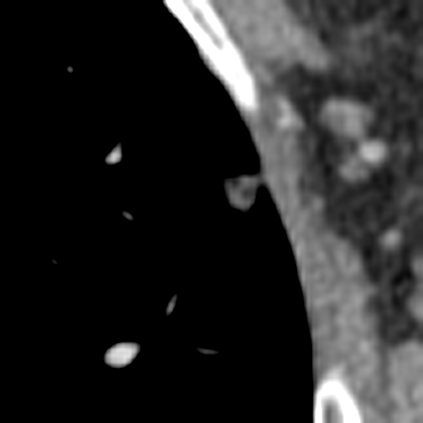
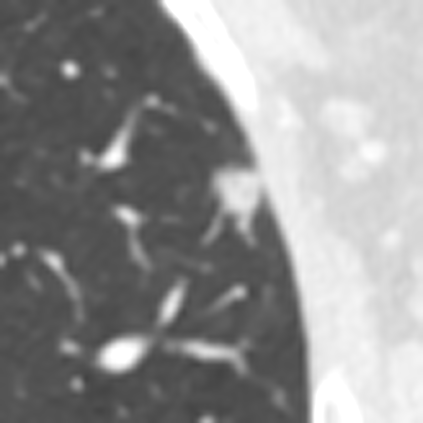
CT of the chest, enlarged axial slice, shown in a soft-tissue window and a lung window.
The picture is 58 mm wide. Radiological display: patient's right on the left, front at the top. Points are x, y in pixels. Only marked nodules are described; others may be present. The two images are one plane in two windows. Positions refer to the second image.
FINDINGS: A solid nodule is seen in the lung; it measures about 0.9 x 0.6 cm on this slice. It is dense throughout, with no ground-glass part. It lies at (244, 194).
Summary: Solid nodule in the lung, mean diameter 0.7 cm.